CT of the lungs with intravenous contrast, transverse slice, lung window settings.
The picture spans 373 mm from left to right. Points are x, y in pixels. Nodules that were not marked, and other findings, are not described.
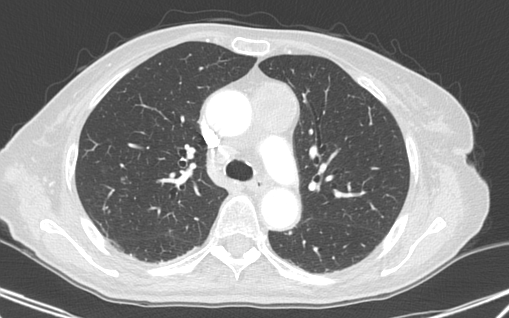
On this image: There are two pulmonary nodules on this slice. (1) 3 mm nodule in the right upper lung, posterior, at (109, 212). (2) 3 mm nodule in the right upper lung, at (122, 179).
Conclusion: Multiple pulmonary nodules in the right lung, up to 3 mm here.